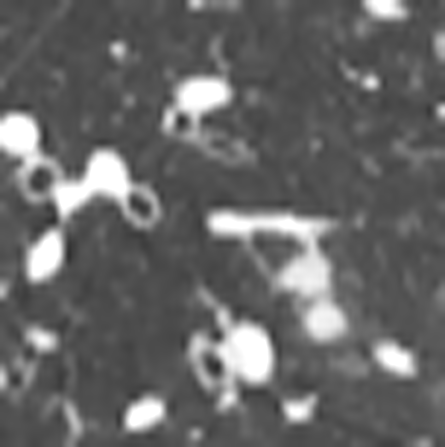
Chest CT, targeted sagittal reformatted image, lung window settings.
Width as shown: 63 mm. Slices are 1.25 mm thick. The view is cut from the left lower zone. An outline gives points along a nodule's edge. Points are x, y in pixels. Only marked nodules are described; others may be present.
- Findings: This plane shows a solid pulmonary nodule of about 13 by 9 mm in the left lower lung.
- Position: Its outline runs through (298, 254) (280, 268) (274, 285) (302, 300) (314, 340) (333, 341) (349, 327) (336, 296) (339, 277) (324, 255).